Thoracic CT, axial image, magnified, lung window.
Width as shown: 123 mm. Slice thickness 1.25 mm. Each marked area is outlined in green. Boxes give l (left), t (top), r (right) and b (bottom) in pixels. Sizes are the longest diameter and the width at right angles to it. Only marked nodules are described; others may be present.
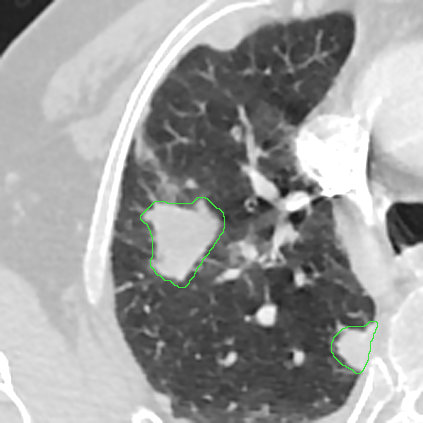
Two nodules are seen on this slice. (1) Solid nodule, 26 by 24 mm, within l=142, t=199, r=222, b=285. (2) Solid nodule, 15 by 11 mm, within l=333, t=323, r=375, b=371.